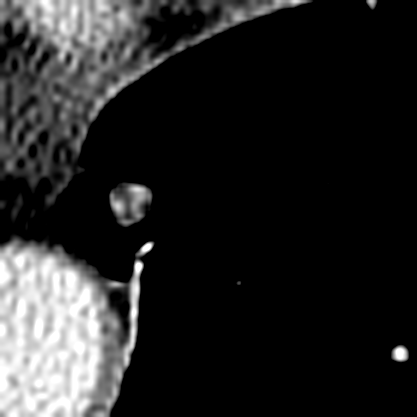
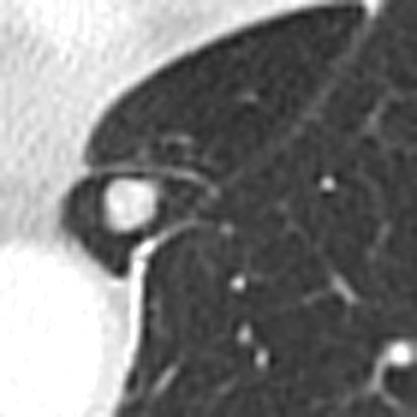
Chest CT, axial image, magnified, shown in a soft-tissue window and a lung window.
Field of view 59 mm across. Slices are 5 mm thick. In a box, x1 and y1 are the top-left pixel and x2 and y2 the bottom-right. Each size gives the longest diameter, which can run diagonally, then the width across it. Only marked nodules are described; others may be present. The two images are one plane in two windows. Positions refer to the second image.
Description: This slice shows a nodule of about 9 mm in the lung. Its bounding box is x1=101 y1=179 x2=160 y2=231.
Conclusion: Nodule in the lung, mean diameter 8 mm.